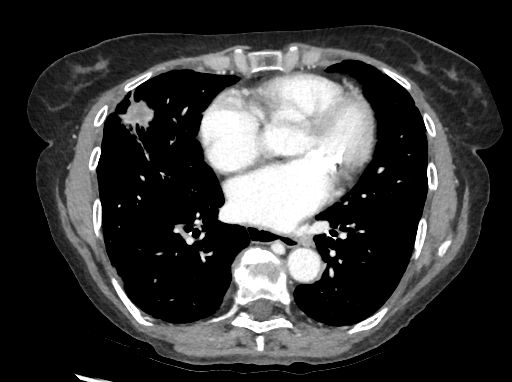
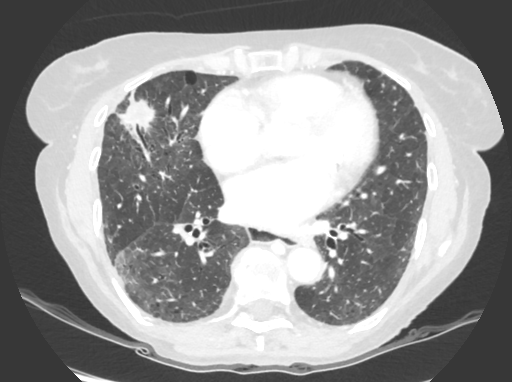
CT of the chest with intravenous contrast, transverse slice at the level of the lower lung zones, shown in a soft-tissue window and a lung window.
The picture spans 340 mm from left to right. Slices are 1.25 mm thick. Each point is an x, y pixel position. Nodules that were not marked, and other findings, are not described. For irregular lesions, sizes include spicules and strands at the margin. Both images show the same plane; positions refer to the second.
Lobulated or irregular solid nodule in the right lower zone, anterior, about 29 by 24 mm. It is of uniform soft-tissue density and hides the vessels within it. It is of soft-tissue attenuation, about 80 HU. It lies at (138, 112).